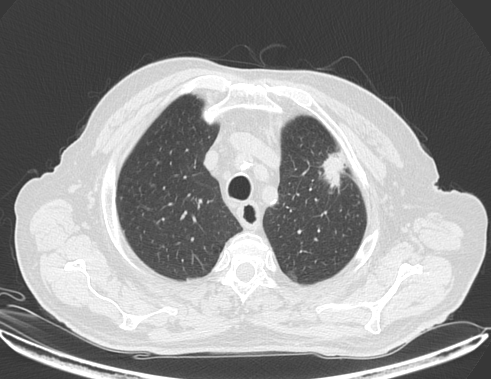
CT of the lungs, transverse slice, lung window.
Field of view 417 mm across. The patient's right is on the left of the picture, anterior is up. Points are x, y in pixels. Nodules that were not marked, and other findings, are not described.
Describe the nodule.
Solid mass in the upper zone of the left lung, abutting the pleura, about 34 by 22 mm.
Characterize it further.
It is dense throughout, with no ground-glass part.
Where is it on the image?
It lies at (335, 163).